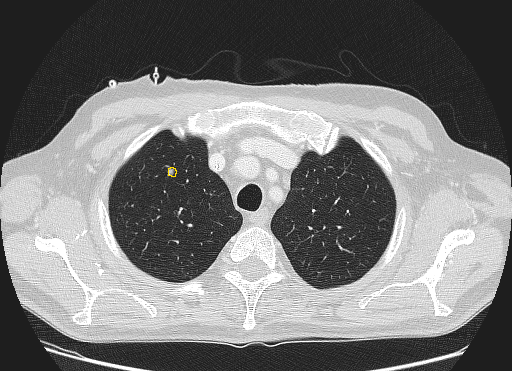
CT of the chest, contrast-enhanced, transverse slice, lung window settings.
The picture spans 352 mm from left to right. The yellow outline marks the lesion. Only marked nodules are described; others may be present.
Description: Solid nodule in the right upper zone, anteriorly, about 5 mm.